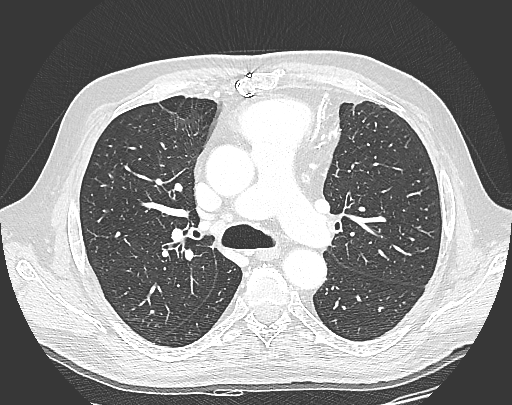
CT of the chest with intravenous contrast, four axial slices from top to bottom, lung window (level -600, width 1500 HU).
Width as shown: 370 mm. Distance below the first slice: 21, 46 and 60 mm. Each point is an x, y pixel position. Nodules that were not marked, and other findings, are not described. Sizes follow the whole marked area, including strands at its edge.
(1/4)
No nodule is recorded at this level.
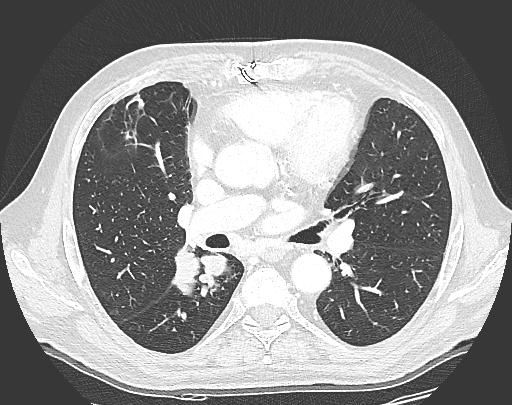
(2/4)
Solid mass in the mid zone of the right lung, about 43 by 38 mm. It is larger on the slices below. Location on the image: (188, 265).
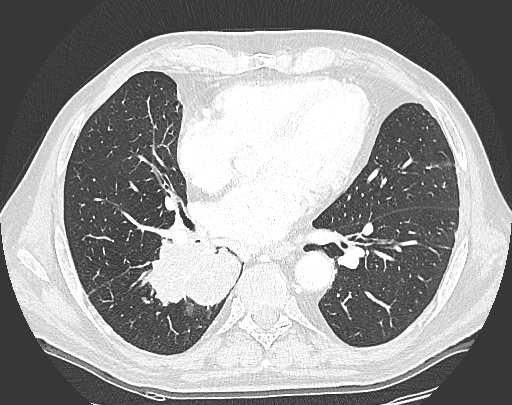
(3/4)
This slice shows a solid mass of about 72 by 53 mm in the mid zone of the right lung, abutting the mediastinal or hilar structures. It lies at (206, 277).
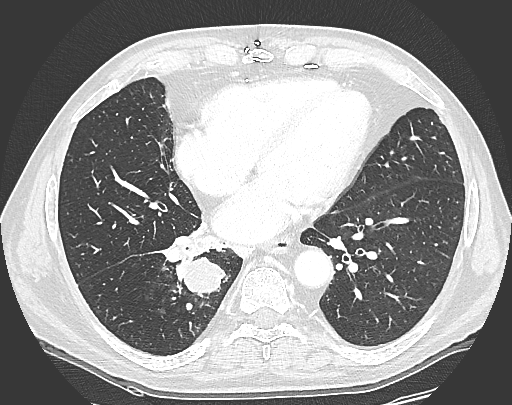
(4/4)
This slice shows two pulmonary lesions. (1) 4 mm lesion in the right lung, posteriorly, away from the chest wall, at (189, 306). (2) 31 by 25 mm solid mass in the right mid zone, at (203, 276).
Summary: Two lesions are seen on these slices in the right lung.